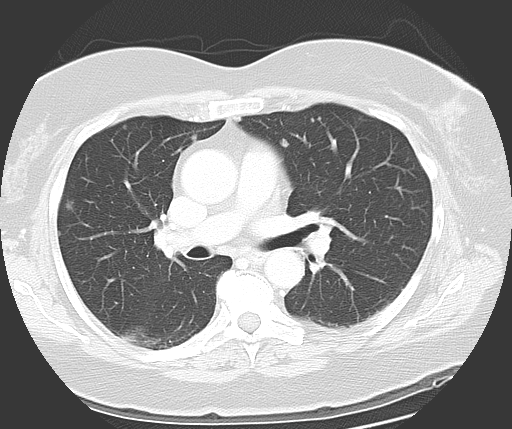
Thoracic CT with intravenous contrast, whole-chest slice followed by magnified views.
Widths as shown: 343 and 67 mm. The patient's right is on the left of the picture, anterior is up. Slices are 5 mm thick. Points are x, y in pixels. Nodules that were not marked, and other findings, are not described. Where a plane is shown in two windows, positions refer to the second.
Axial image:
Five nodules are seen on this slice. (1) Nodule, 4 mm, in the mid zone of the right lung, in contact with the chest wall pleura, at (59, 233). (2) Nodule, 5 mm, in the mid zone of the right lung, at (70, 206). (3) 4 mm nodule in the right mid zone, anterior, subpleural, at (124, 126). (4) 5 mm nodule in the right mid zone, anteriorly, close to the pleura, at (195, 137). (5) Nodule, 7 by 5 mm, in the mid zone of the left lung, anterior, at (284, 143).
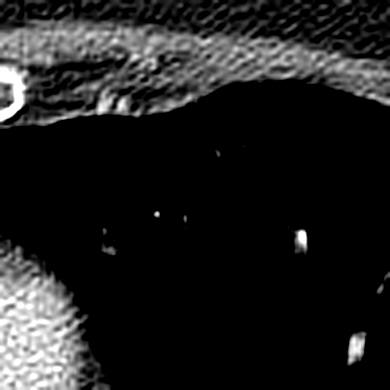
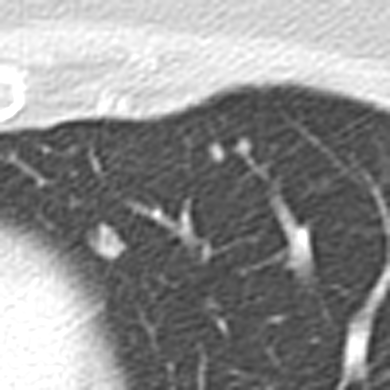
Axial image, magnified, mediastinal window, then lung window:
This slice shows a nodule of about 7 by 5 mm in the lung. It lies at (112, 249).
Impression: These slices show multiple nodules in both lungs.